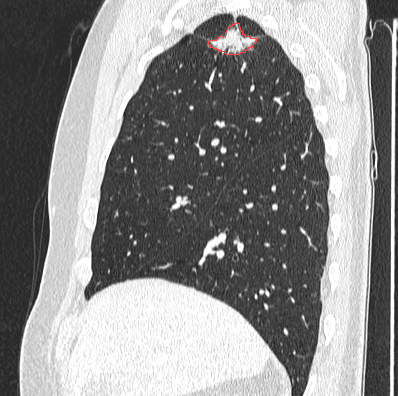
CT of the lungs, sagittal reformat, lung window.
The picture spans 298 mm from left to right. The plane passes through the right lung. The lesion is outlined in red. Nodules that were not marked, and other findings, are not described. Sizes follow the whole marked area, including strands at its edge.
{"findings": "There is an irregularly shaped solid mass in the right apical lung, measuring about 3.5 x 2.2 cm."}